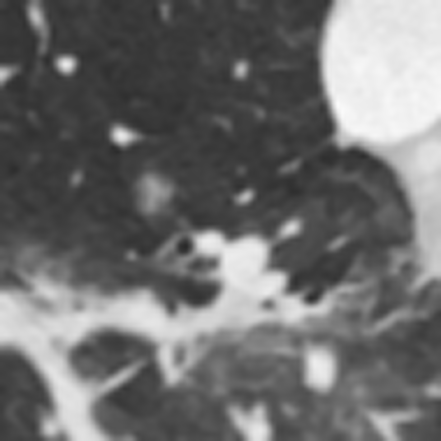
Thoracic CT, targeted axial image, lung window settings.
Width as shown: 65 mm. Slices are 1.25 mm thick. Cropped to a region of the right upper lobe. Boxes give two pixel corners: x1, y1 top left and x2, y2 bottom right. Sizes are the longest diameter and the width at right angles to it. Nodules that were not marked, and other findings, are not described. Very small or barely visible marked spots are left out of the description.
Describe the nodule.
This slice shows a ground-glass pulmonary nodule of about 0.5 x 0.4 cm in the right upper lobe.
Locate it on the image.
Its bounding box is x1=139 y1=181 x2=169 y2=208.